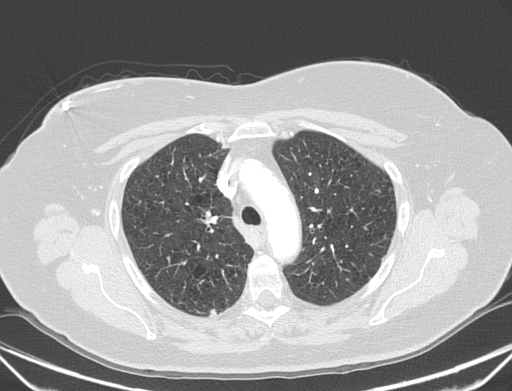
CT of the lungs, four axial slices from top to bottom, lung window (level -600, width 1600 HU).
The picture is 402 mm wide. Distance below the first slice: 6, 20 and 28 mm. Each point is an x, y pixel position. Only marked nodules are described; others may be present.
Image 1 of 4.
A solid nodule is seen in the right upper lung, posterior; it measures about 6 mm on this slice. It is larger on the slices below. It lies at (213, 313).
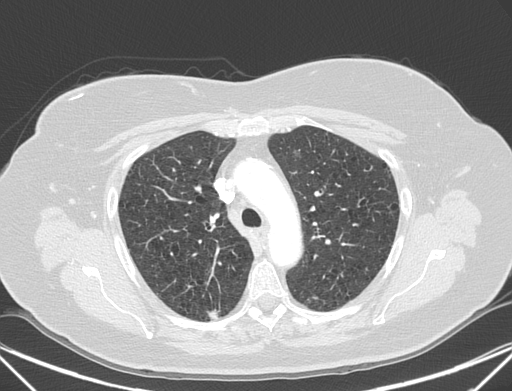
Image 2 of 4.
A solid nodule is seen in the upper zone of the right lung, posteriorly, against the costal pleura; it measures about 11 x 10 mm on this slice. Position: (214, 314).
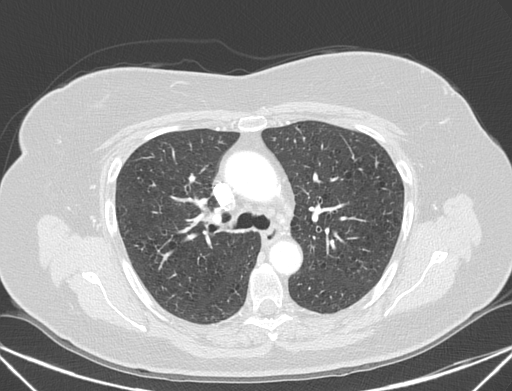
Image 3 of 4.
No nodule is marked on this slice.
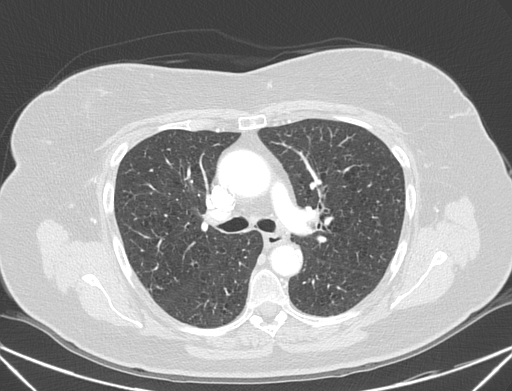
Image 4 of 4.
No marked nodule on this slice.
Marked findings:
Solid nodule in the right upper zone, up to 11 mm on these images.